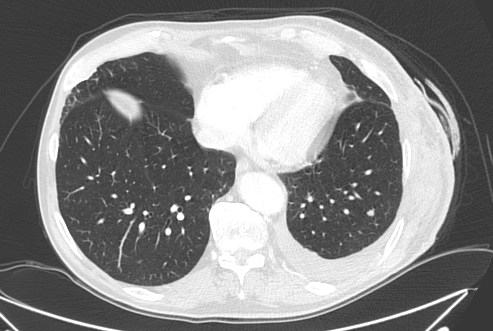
Thoracic CT, contrast-enhanced, axial image, lung window settings.
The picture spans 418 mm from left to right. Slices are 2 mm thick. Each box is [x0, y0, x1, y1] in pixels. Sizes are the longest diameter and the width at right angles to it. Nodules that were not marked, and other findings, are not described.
On this image: There is a pulmonary nodule in the left lower zone, posteriorly, measuring about 0.9 x 0.7 cm. Its bounding box is [366, 209, 375, 217].
IMPRESSION: Left lower lung: pulmonary nodule, mean diameter 0.8 cm.